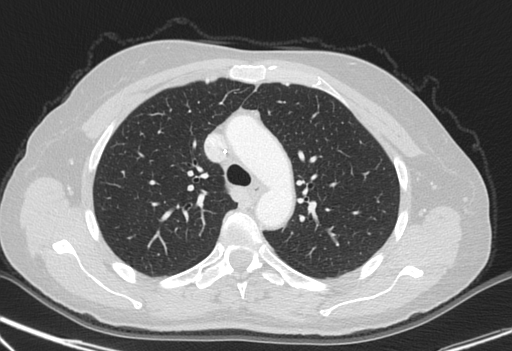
CT of the chest, contrast-enhanced, series of six axial images, cranial to caudal, lung window.
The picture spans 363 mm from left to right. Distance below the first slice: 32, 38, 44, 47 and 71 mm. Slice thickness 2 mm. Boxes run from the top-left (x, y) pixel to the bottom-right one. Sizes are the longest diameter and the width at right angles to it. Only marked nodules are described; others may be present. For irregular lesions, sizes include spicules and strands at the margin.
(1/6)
No marked nodule on this slice.
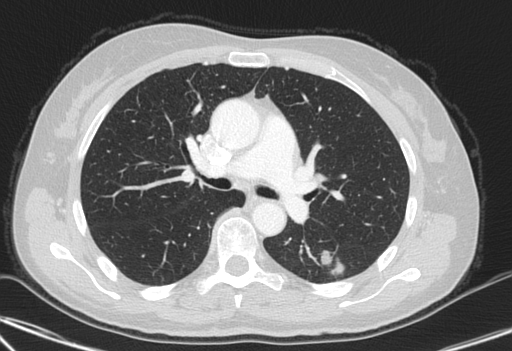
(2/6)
There are two pulmonary nodules on this slice. (1) 11 x 9 mm solid nodule in the mid zone of the left lung, posteriorly, within (321, 250) to (333, 265). (2) 12 x 8 mm solid nodule in the left mid zone, posterior, within (331, 258) to (344, 274).
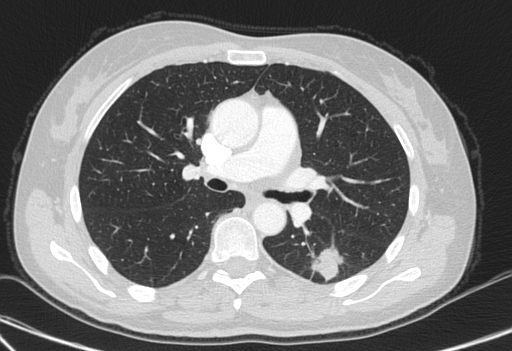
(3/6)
There is a solid nodule in the left mid zone, posterior, measuring about 28 x 21 mm. It is of uniform soft-tissue density and hides the vessels within it. Location on the image: (312, 244) to (343, 282).
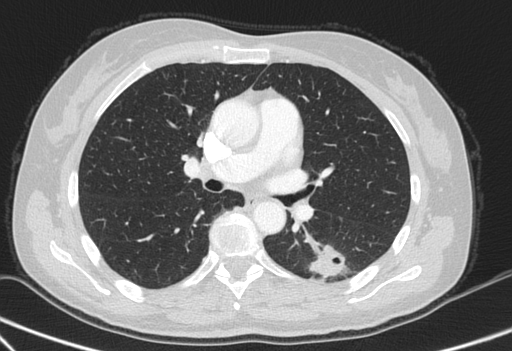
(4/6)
There is a solid nodule in the mid zone of the left lung, posterior, measuring about 27 x 24 mm. It lies within (309, 244) to (344, 278).
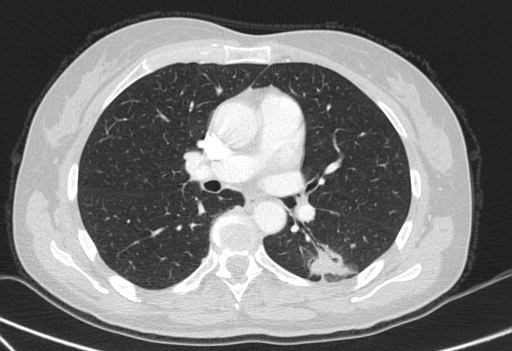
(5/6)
Irregular solid lung mass in the left mid zone, posteriorly, about 33 x 27 mm. Position: (309, 244) to (355, 281).
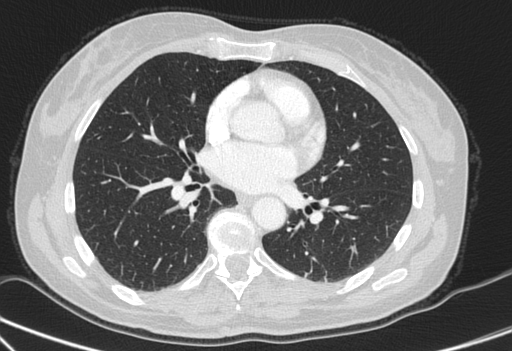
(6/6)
No nodule is recorded at this level.
Conclusion: Multiple pulmonary lesions in the left lung.